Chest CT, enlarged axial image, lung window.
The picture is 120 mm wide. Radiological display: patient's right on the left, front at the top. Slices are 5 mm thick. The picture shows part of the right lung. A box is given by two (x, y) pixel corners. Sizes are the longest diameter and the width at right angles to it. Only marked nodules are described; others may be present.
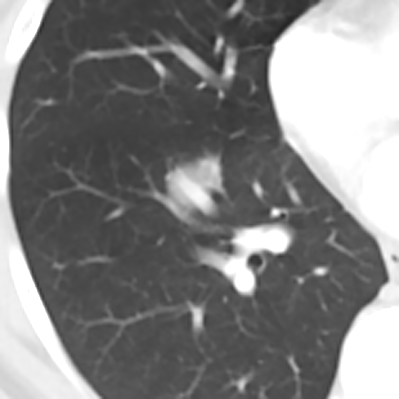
This slice shows a solid nodule of about 20 by 15 mm in the right lung. Position: (170, 154)-(220, 213).